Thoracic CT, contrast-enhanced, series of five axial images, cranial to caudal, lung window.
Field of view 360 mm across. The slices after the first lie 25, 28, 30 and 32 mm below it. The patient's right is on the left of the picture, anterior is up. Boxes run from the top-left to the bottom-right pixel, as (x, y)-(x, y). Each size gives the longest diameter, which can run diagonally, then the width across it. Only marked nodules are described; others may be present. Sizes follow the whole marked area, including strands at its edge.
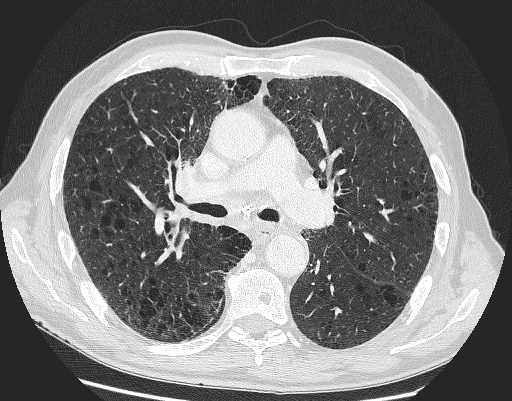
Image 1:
No marked nodule on this slice.
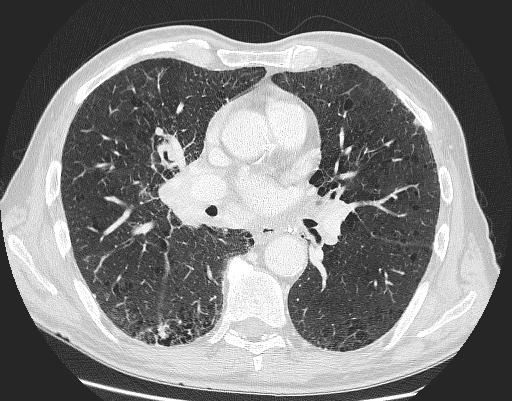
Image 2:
A solid nodule is seen in the right mid zone, posterior; it measures about 15 x 11 mm on this slice. Position: (157, 320)-(170, 339).
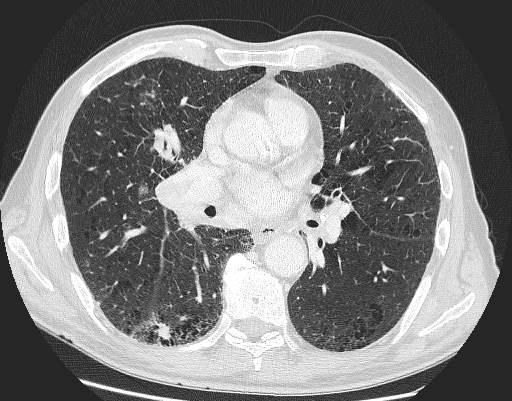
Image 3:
There is a solid nodule in the right mid lung, posteriorly, measuring about 13 x 11 mm. Position: (155, 324)-(172, 340).
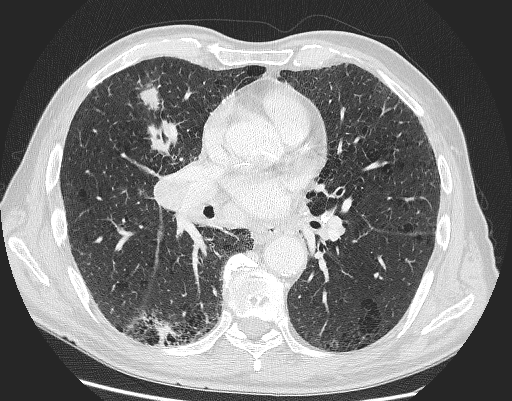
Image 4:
This slice shows two pulmonary nodules. (1) Solid mass, 22 x 15 mm, in the right lung, anteriorly, within (139, 82)-(159, 111). (2) 20 x 14 mm solid nodule in the right mid lung, posterior, abutting the pleura, within (154, 320)-(176, 344).
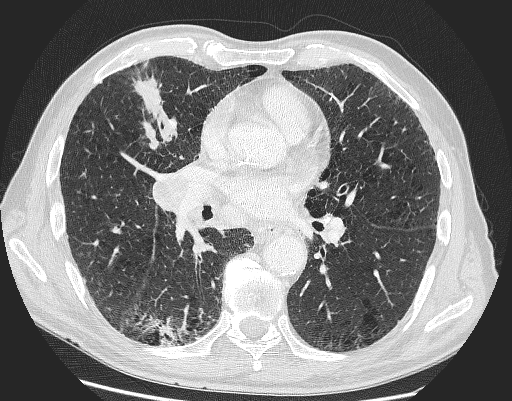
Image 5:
There are two pulmonary nodules on this slice. (1) Solid mass, 30 x 16 mm, in the right lung, anteriorly, within (135, 77)-(161, 118). (2) Solid nodule, 27 x 17 mm, in the right mid zone, posteriorly, in contact with the chest wall pleura, within (143, 315)-(175, 343).
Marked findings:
These slices show two nodules in the right lung.